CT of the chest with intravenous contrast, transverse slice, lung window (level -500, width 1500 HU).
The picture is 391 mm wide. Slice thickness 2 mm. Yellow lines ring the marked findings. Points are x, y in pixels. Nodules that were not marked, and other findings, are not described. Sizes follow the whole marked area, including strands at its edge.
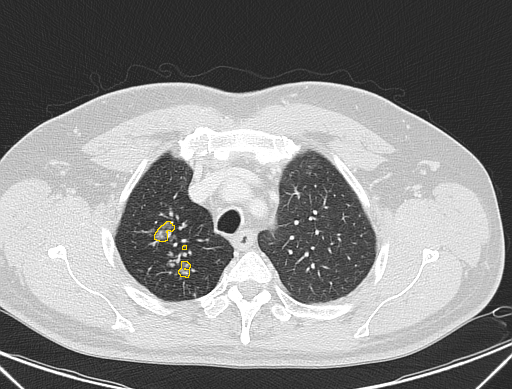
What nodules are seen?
This slice shows at least three nodules. (1) Irregular nodule or cluster of touching nodules, 1.7 x 1.1 cm, in the right upper lobe, at (161, 235). (2) Nodule, 0.3 x 0.2 cm, in the right upper zone, away from the chest wall, at (184, 247). (3) Cluster of touching nodules or irregular nodule, 1.2 x 0.9 cm, in the right upper lung, posterior, away from the chest wall, at (183, 272).